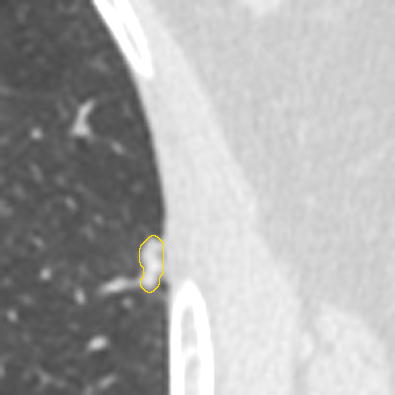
CT of the lungs, targeted axial slice, lung window settings.
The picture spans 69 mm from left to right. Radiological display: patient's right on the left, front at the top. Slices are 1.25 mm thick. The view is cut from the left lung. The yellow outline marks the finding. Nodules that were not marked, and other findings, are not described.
Solid lung nodule in the left lung, abutting the pleura, about 9 x 4 mm. It is of uniform soft-tissue density and hides the vessels within it.